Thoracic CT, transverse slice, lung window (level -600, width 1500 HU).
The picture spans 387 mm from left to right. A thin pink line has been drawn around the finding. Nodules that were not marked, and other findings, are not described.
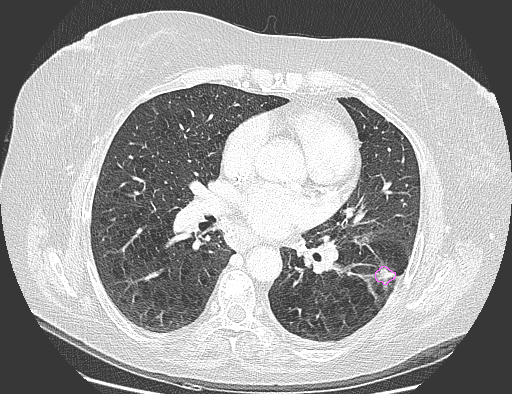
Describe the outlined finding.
There is a solid nodule in the left mid lung, posterior, peripheral, measuring about 14 x 13 mm.